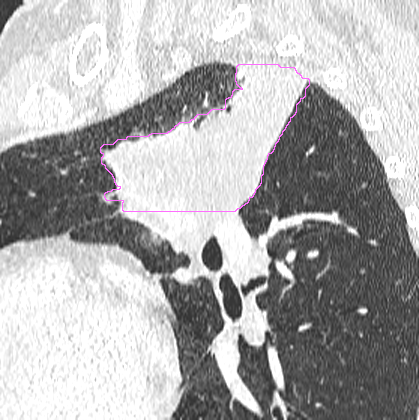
Chest CT, magnified sagittal reformat, lung window (level -600, width 1500 HU).
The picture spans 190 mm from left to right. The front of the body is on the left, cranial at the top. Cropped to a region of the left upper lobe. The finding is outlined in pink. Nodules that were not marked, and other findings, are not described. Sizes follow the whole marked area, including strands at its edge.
A lobulated or irregular solid lung mass is seen in the left upper lobe; it measures about 10.5 x 5.5 cm on this plane.